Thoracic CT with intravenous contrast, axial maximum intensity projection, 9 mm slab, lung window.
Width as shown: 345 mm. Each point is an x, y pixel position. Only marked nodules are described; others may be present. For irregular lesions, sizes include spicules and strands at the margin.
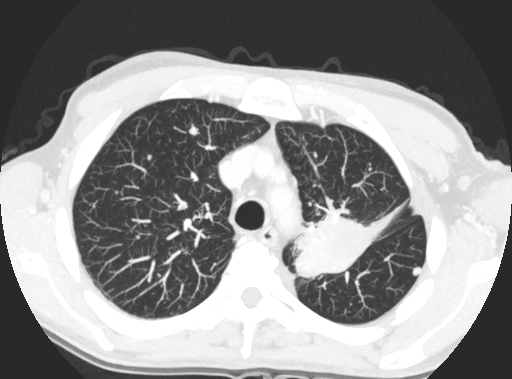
Findings: At least three lesions are seen on this projection. (1) Nodule, 6 mm, in the right upper lung, anterior, at (194, 130). (2) 77 by 40 mm irregular mass or group of merging nodules in the left upper lobe, at (335, 245). (3) 8 mm solid nodule in the upper zone of the left lung, posterior, at (417, 271).
Conclusion: Multiple pulmonary lesions in both lungs, up to 77 mm here.